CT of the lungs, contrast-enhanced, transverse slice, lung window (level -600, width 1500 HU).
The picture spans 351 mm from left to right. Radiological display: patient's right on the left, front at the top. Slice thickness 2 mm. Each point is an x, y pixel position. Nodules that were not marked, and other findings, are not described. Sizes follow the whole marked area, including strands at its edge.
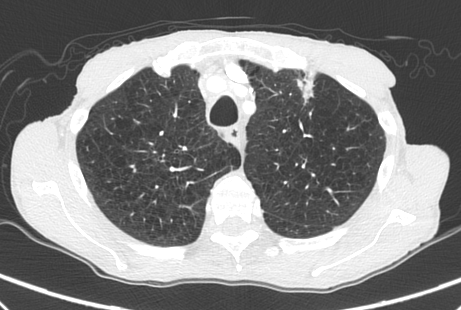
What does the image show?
An irregular solid nodule is seen in the left upper lung, anteriorly, abutting the pleura; it measures about 26 x 18 mm on this slice.
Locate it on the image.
It lies at (307, 86).